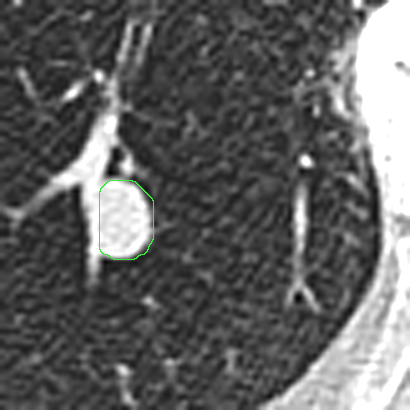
Chest CT, targeted transverse slice, lung window.
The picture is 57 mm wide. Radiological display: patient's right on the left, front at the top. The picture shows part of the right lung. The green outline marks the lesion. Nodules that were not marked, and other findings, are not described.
Findings: Solid lung nodule in the right lung, away from the chest wall, about 11 by 9 mm. It is dense throughout, with no ground-glass part.